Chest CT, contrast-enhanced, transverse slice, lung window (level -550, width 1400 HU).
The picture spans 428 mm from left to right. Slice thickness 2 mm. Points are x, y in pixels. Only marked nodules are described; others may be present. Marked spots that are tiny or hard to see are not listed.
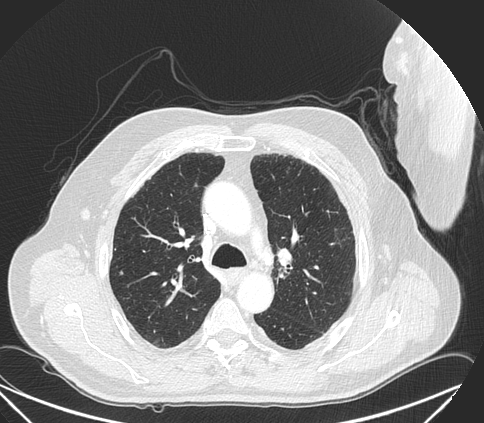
Description: Nodule in the upper zone of the right lung, about 4 mm. Location on the image: (122, 273).